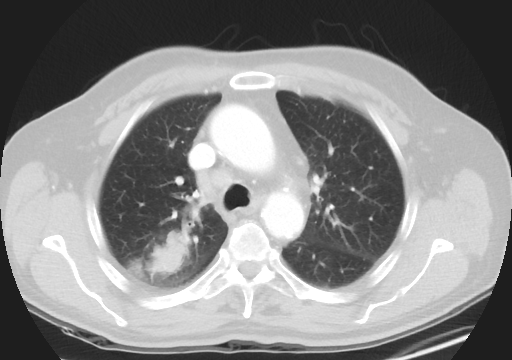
CT of the chest with intravenous contrast, axial image, lung window.
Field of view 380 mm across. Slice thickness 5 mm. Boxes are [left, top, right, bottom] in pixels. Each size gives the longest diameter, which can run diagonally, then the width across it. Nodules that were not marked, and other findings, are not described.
An irregularly shaped solid mass is seen in the right upper zone, posterior, abutting the pleura; it measures about 58 x 30 mm on this slice. It is of uniform soft-tissue density and hides the vessels within it. Its bounding box is [125, 226, 193, 281].